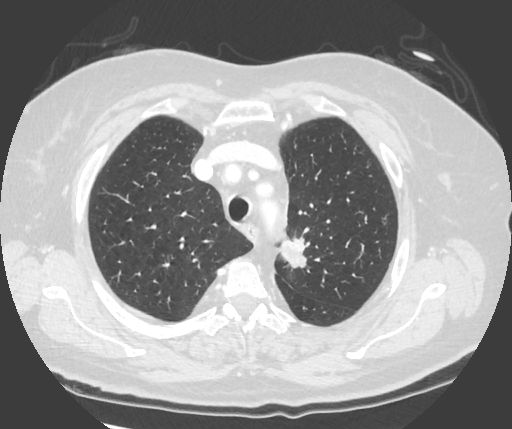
CT of the lungs, axial image, lung window settings.
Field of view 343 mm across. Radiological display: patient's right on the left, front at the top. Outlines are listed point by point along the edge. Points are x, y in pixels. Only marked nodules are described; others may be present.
FINDINGS: A solid nodule is seen in the left upper lobe; it measures about 2.3 x 1.8 cm on this slice. Its edge follows (303, 238) (299, 240) (294, 239) (293, 242) (288, 239) (283, 241) (281, 252) (293, 268) (298, 266) (300, 268) (304, 268) (306, 259) (302, 255) (304, 248).
Impression: Left upper lobe: solid nodule, 2.3 cm.